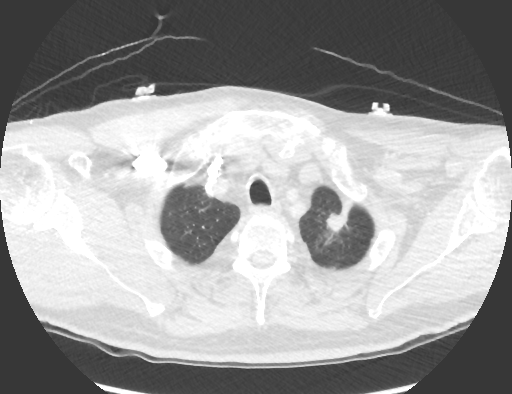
Thoracic CT, transverse slice, lung window (level -600, width 1500 HU).
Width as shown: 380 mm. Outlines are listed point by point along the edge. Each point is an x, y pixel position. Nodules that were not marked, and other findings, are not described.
FINDINGS: Solid lung mass in the apical zone of the left lung, about 2.5 x 1.4 cm. Outline: 352,204 347,204 340,212 333,212 330,215 326,224 331,230 337,232 345,225 348,218 348,212.